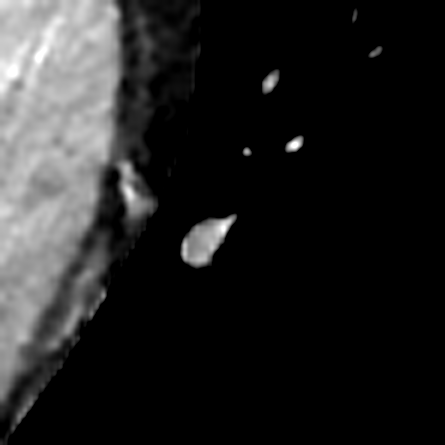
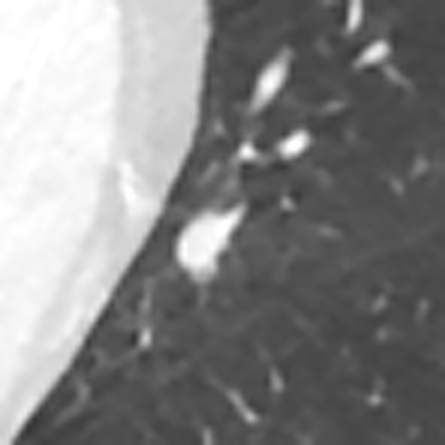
CT of the chest, axial image, magnified, shown in a soft-tissue window and a lung window.
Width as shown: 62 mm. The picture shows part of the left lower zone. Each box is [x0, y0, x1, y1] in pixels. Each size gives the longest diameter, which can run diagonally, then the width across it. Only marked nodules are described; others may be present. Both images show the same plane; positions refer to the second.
Description: There is an oval solid pulmonary nodule in the lower zone of the left lung, measuring about 1.0 x 0.8 cm. Its bounding box is [175, 211, 231, 285].
Conclusion: Solid pulmonary nodule in the left lower zone, 1.0 cm.